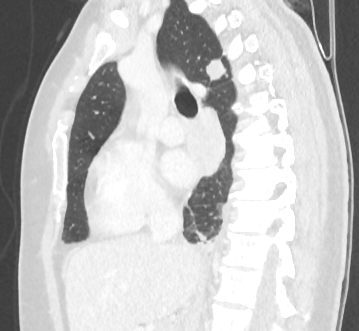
CT of the chest, contrast-enhanced, sagittal reformat, lung window.
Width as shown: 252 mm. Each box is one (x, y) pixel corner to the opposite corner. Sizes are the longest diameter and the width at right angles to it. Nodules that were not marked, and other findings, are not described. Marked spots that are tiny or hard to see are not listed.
FINDINGS: A solid nodule is seen in the lung; it measures about 15 by 13 mm on this plane. Its bounding box is (206, 61) to (225, 79).